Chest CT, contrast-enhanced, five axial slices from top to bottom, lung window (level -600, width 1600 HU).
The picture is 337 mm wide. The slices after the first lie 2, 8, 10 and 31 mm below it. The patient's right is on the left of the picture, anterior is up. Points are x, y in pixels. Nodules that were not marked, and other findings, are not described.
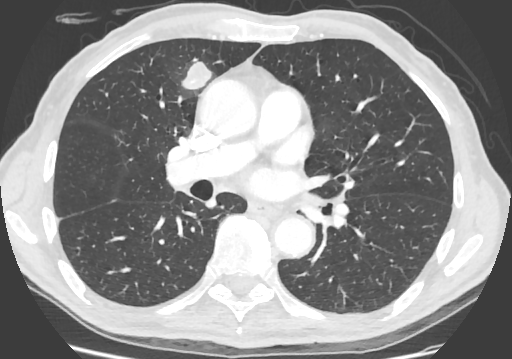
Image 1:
Solid nodule in the right mid lung, anterior, abutting the mediastinal or hilar structures, about 21 by 16 mm. It is of uniform soft-tissue density and hides the vessels within it. Location on the image: (198, 76).
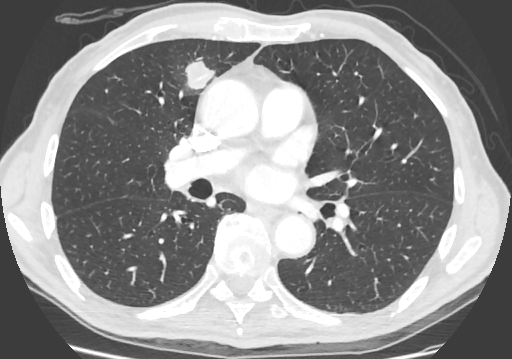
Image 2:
At this level it is about 20 by 19 mm. Location on the image: (198, 75).
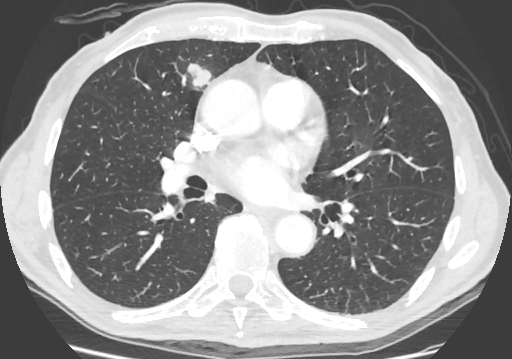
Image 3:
The nodule measures about 18 by 14 mm here. Location on the image: (203, 77).
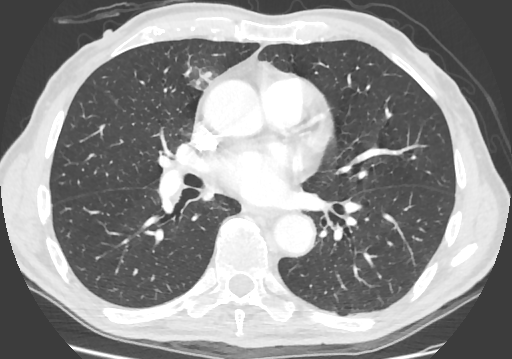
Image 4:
At this level it is about 6 mm. It lies at (208, 74).
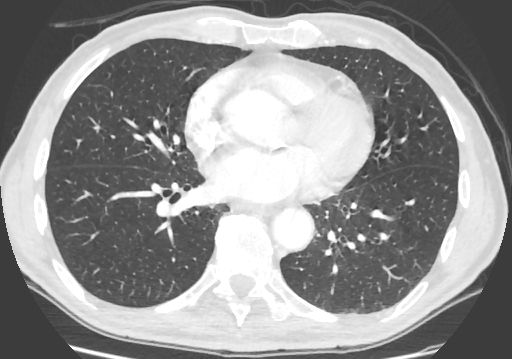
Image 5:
No nodule is marked on this slice.
IMPRESSION: Solid nodule in the right mid zone, up to 21 mm on these images.